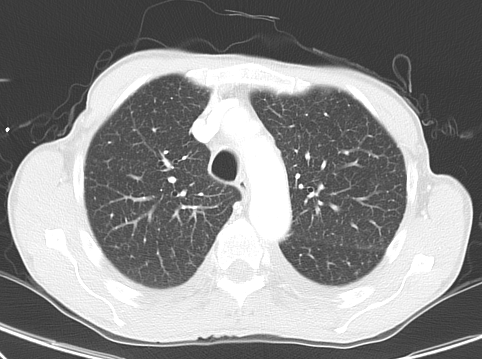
CT of the lungs, contrast-enhanced, series of six axial images, cranial to caudal, lung window settings.
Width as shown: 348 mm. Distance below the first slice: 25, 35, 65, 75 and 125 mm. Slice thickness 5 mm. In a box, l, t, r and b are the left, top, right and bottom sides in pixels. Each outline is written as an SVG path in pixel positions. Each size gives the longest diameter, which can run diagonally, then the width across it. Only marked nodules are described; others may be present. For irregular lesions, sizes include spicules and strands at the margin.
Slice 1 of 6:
No nodule is recorded at this level.
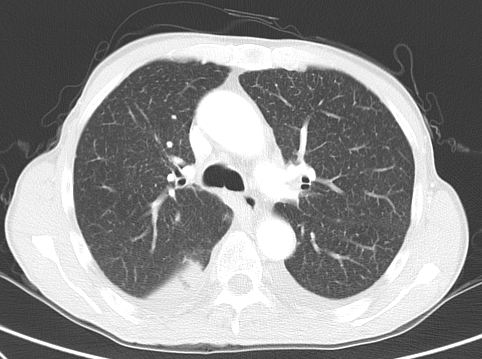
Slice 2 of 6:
There is a solid mass in the right mid zone, posterior, measuring about 4.5 x 1.8 cm. Location on the image: l=147, t=261, r=202, b=299.
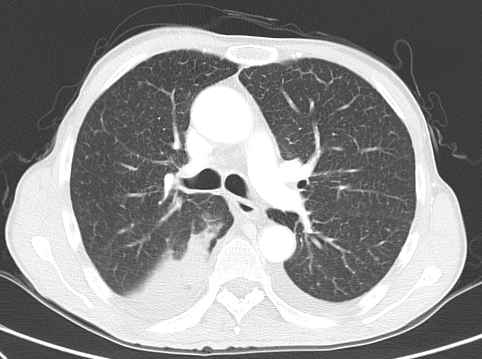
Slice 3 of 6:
The mass measures about 8.0 x 3.3 cm here. It is of uniform soft-tissue density and hides the vessels within it. Its outline runs through M214 232L200 231L194 234L189 247L180 259L174 258L170 252L148 282L125 297L149 306H166L179 301L194 288L202 276Z.
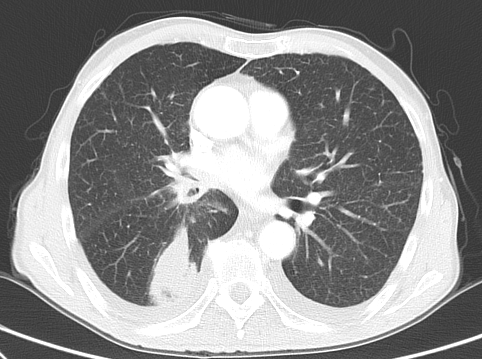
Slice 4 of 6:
At this level it is about 5.9 x 3.2 cm. Location on the image: l=149, t=227, r=196, b=305.
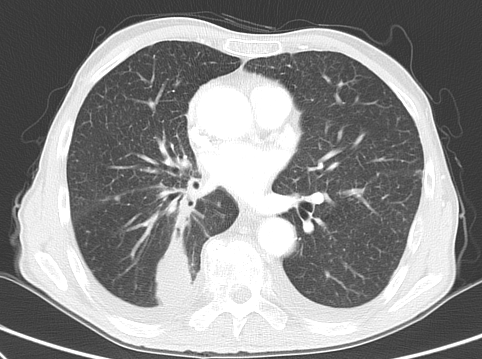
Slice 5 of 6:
About 7.5 x 2.8 cm here. Its bounding box is l=156, t=205, r=193, b=308.
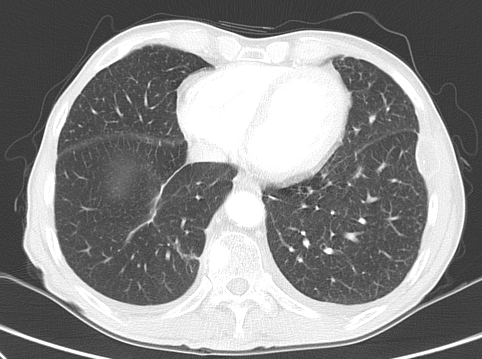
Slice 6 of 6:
No nodule is marked on this slice.
Impression: Solid mass in the right mid lung, up to 8.0 cm on these images.